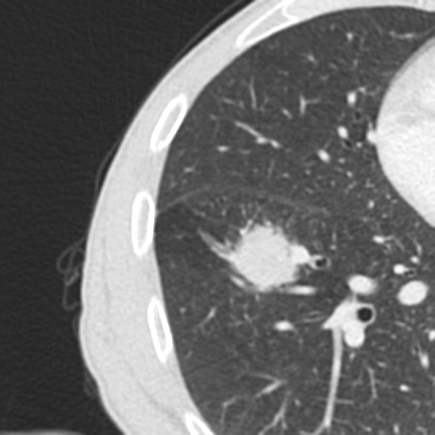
CT of the chest, axial image, magnified, lung window settings.
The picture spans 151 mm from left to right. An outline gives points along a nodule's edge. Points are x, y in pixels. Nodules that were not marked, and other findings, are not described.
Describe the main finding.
A solid mass is seen in the lung; it measures about 2.5 x 2.2 cm on this slice.
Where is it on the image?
Its edge follows 242,235 242,243 230,257 230,261 260,290 270,290 298,280 298,264 294,260 297,246 295,239 259,225.